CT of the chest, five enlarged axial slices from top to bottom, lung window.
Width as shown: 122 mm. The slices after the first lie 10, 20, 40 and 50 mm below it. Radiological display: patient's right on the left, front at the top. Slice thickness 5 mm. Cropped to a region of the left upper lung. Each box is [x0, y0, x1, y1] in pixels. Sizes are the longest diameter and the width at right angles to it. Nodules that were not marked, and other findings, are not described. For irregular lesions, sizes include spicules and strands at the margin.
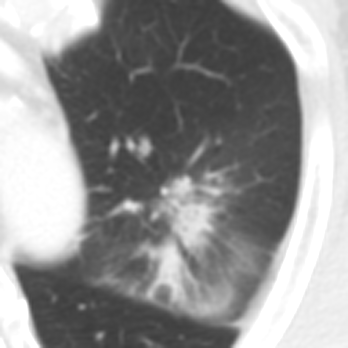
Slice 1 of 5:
A solid mass is seen in the left upper zone; it measures about 45 by 25 mm on this slice. Position: [139, 180, 214, 308].
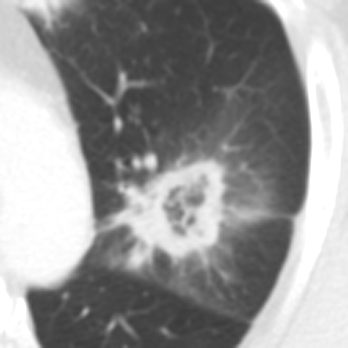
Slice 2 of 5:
There is a solid mass in the left upper zone, away from the chest wall, measuring about 50 by 38 mm. Position: [110, 157, 228, 270].
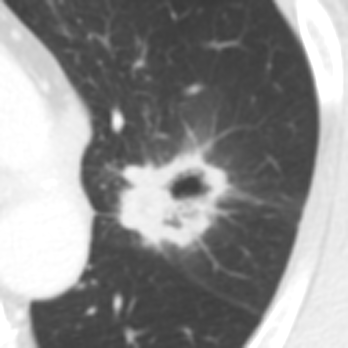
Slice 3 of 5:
A solid mass is seen in the left upper zone, surrounded by aerated lung; it measures about 42 by 36 mm on this slice. Its bounding box is [119, 146, 228, 253].
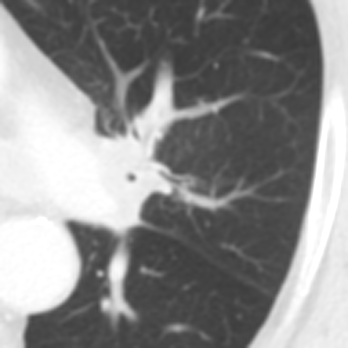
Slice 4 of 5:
This slice shows a solid mass of about 33 by 22 mm in the left upper lung. Its bounding box is [99, 138, 170, 225].
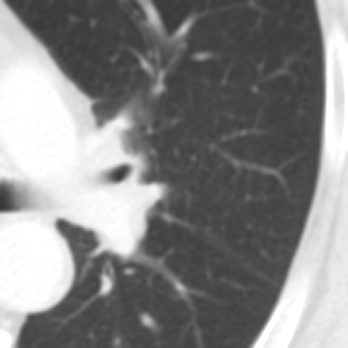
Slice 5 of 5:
A solid mass is seen in the left upper lung; it measures about 17 by 16 mm on this slice. Position: [88, 122, 131, 165].
Summary: Solid mass in the upper zone of the left lung, up to 50 mm on these images.